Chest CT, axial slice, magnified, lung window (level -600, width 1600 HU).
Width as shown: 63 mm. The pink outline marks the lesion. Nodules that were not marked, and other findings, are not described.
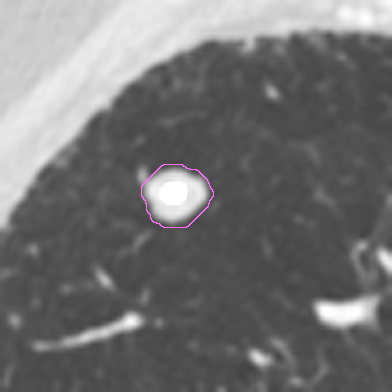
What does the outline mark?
This slice shows a nodule of about 11 x 10 mm in the lung.